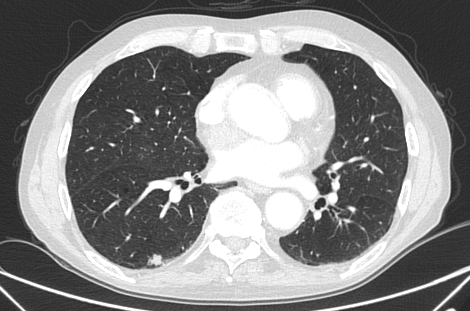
CT of the chest, an overview slice, then enlarged views.
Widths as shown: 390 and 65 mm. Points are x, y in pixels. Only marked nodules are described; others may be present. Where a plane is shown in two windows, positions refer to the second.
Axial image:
A solid nodule is seen in the right lung, posteriorly; it measures about 13 by 11 mm on this slice. Position: (157, 260).
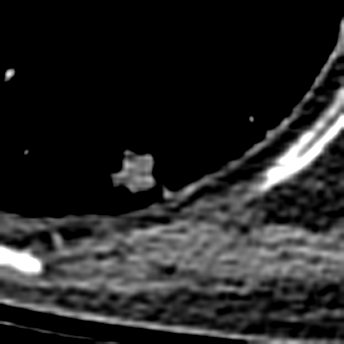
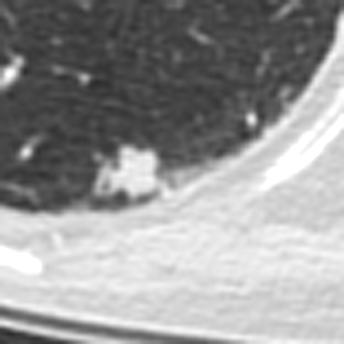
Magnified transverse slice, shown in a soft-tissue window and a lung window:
This slice shows a solid nodule of about 13 by 11 mm in the lung.
Impression: Solid nodule in the right lung, up to 13 mm on these images.